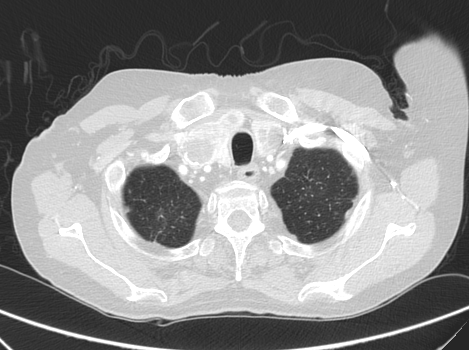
CT of the lungs, contrast-enhanced, series of seven axial images, cranial to caudal, lung window settings.
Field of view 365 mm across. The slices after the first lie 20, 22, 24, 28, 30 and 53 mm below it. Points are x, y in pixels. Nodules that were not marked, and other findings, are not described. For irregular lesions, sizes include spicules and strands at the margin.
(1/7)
No nodule is marked on this slice.
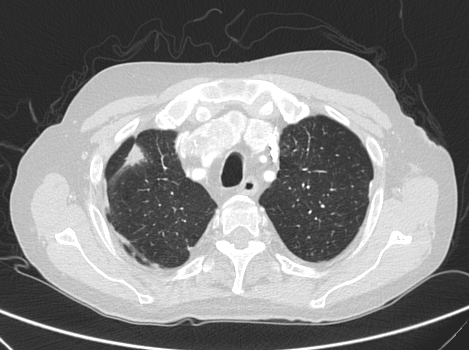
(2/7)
Solid pulmonary nodule in the right upper lobe, anterior, about 2.2 x 1.4 cm. Position: (135, 155).
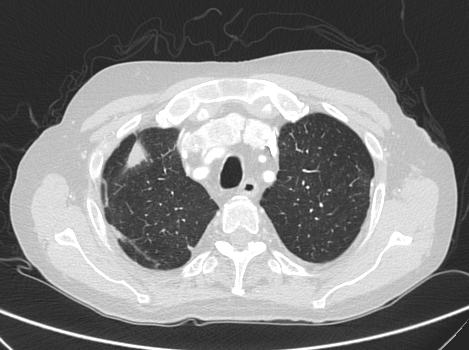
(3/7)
The pulmonary nodule measures about 2.3 x 1.5 cm here. It is dense throughout, with no ground-glass part. Position: (138, 154).
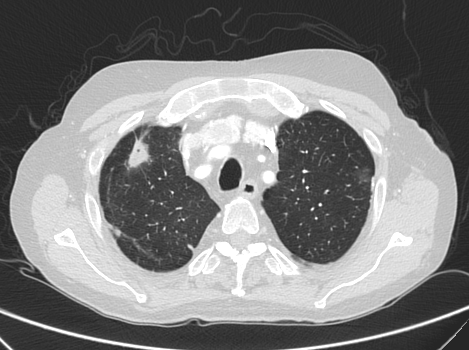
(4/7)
The pulmonary nodule measures about 2.4 x 1.7 cm here. It lies at (140, 154).
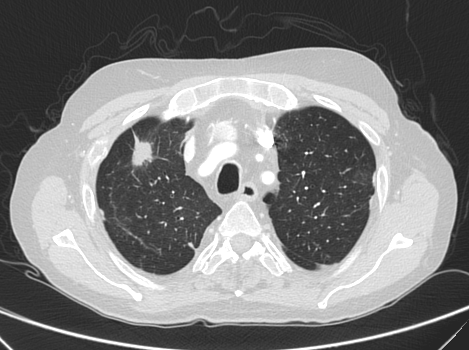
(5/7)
It measures about 2.4 x 1.6 cm on this slice. It lies at (143, 151).
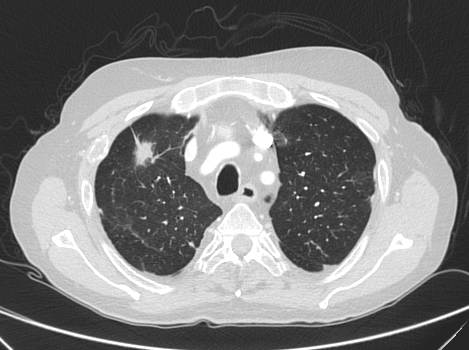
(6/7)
At this level it is about 2.4 x 1.7 cm. Location on the image: (144, 151).
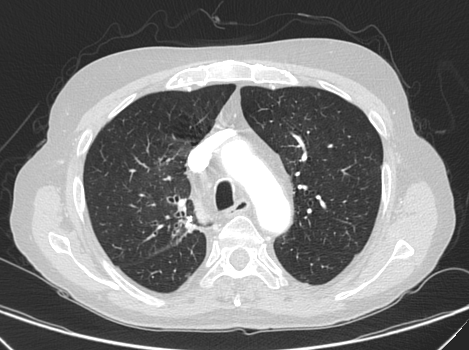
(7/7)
No nodule is recorded at this level.
Impression: Solid pulmonary nodule in the right upper lobe. It measures 2.4 x 1.7 cm on its widest slice and 18 mm from top to bottom, volume about 3 mL.